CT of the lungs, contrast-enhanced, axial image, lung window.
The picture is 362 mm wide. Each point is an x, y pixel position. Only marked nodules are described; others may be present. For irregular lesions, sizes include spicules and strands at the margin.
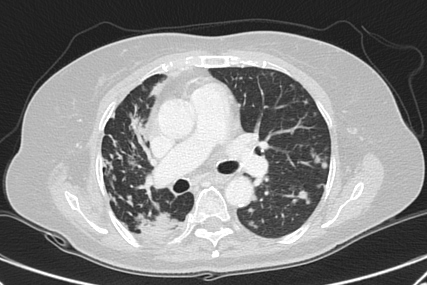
- Findings: At least ten nodules are seen on this slice. (1) 0.3 x 0.3 cm pulmonary nodule in the mid zone of the left lung, anterior, subpleural, at (241, 78). (2) Pulmonary nodule, 0.4 x 0.4 cm, in the mid zone of the left lung, posteriorly, at (251, 210). (3) 0.8 x 0.4 cm cluster of touching nodules or irregular nodule in the mid zone of the left lung, posteriorly, subpleural, at (251, 223). (4) Pulmonary nodule, 0.3 x 0.2 cm, in the mid zone of the left lung, at (301, 146). (5) 1.5 x 1.2 cm irregular nodule or cluster of touching nodules in the left mid zone, posterior, at (303, 195). (6) Pulmonary nodule, 0.3 x 0.2 cm, in the left mid zone, anteriorly, at (306, 101). (7) 0.2 x 0.2 cm pulmonary nodule in the left mid zone, at (314, 137). (8) Pulmonary nodule, 0.4 x 0.3 cm, in the left mid lung, anteriorly, peripheral, at (315, 115). (9) 2.1 x 1.2 cm irregular nodule or cluster of touching nodules in the left mid lung, peripheral, at (317, 160). (10) Cluster of touching nodules or irregular nodule, 0.7 x 0.5 cm, in the left mid zone, at (318, 186).